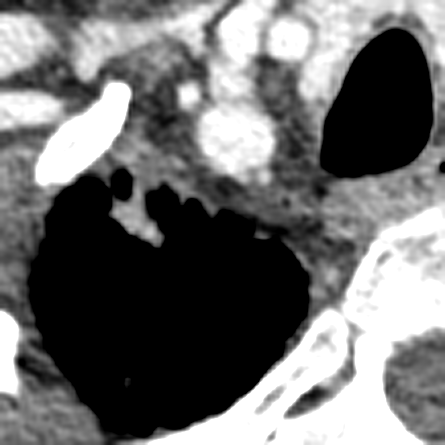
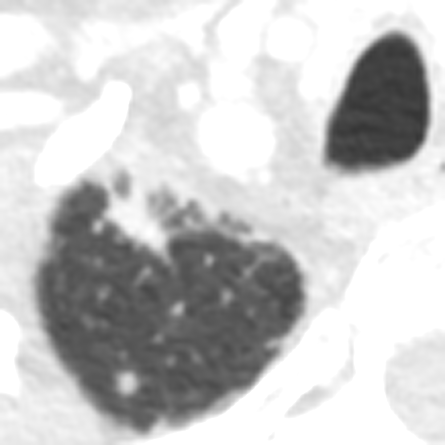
CT of the lungs, axial image, magnified, shown in a soft-tissue window and a lung window.
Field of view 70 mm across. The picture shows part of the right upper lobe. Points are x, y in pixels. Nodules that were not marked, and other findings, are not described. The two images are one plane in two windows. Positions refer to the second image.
Description: This slice shows two pulmonary nodules. (1) 5 mm nodule in the right lung, at (128, 383). (2) Solid nodule, 14 by 9 mm, in the right upper lobe, against the costal pleura, at (128, 215).
Impression: Two pulmonary nodules, the largest 14 mm on this slice.